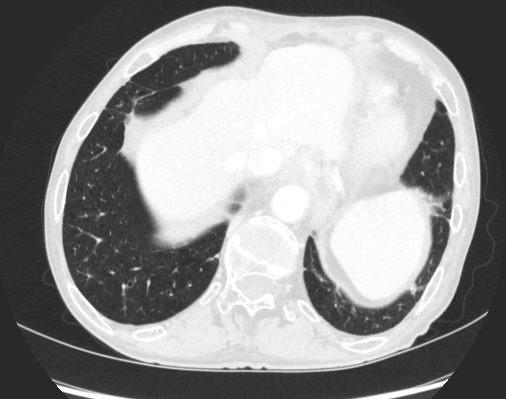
CT of the lungs, contrast-enhanced, transverse slice, lung window settings.
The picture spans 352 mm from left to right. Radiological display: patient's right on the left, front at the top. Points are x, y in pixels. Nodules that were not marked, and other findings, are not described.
Findings: Cluster of touching nodules or irregular nodule in the left lung, posteriorly, about 1.0 x 0.7 cm. It lies at (414, 288).